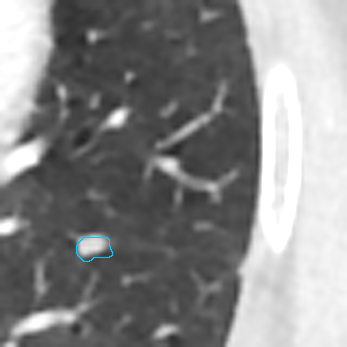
CT of the lungs, magnified axial slice, lung window.
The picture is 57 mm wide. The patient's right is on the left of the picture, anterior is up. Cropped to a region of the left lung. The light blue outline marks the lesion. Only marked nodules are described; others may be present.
{"findings": "A lesion is seen in the left lung, away from the chest wall; it measures about 6 x 4 mm on this slice."}